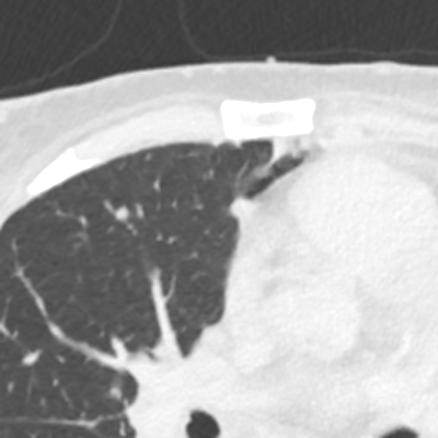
Chest CT, axial image, magnified, lung window (level -600, width 1600 HU).
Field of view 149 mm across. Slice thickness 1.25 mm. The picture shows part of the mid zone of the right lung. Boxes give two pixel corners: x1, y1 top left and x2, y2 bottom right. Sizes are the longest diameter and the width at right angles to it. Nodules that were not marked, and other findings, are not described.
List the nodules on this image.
This slice shows three pulmonary nodules. (1) Pulmonary nodule, 0.6 x 0.5 cm, in the right lung, away from the chest wall, within x1=115 y1=208 x2=128 y2=222. (2) Lesion, 1.0 x 0.7 cm, in the mid zone of the right lung, within x1=228 y1=197 x2=254 y2=218. (3) 1.6 x 0.9 cm lesion in the right mid zone, within x1=273 y1=137 x2=313 y2=159.